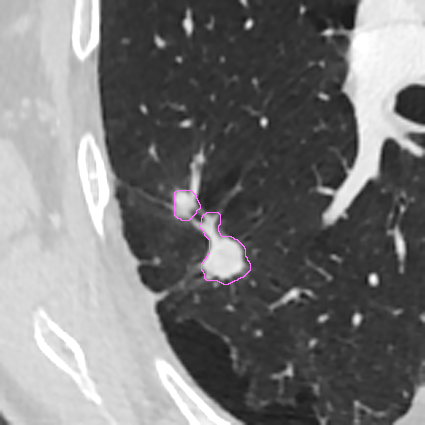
Thoracic CT, targeted axial slice, lung window settings.
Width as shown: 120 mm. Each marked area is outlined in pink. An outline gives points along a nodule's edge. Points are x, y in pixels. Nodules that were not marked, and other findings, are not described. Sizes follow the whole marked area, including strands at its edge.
FINDINGS: This slice shows at least two nodules. (1) 8 mm solid nodule, subpleural, outline (178, 192) (176, 214) (188, 218) (198, 205) (190, 192). (2) 20 by 13 mm cluster of touching nodules or irregular nodule, subpleural, outline (207, 214) (201, 226) (211, 239) (211, 253) (203, 269) (207, 278) (227, 282) (242, 275) (248, 264) (242, 247) (236, 241) (219, 237) (216, 231) (218, 215).
Conclusion: Multiple pulmonary nodules, up to 20 mm here.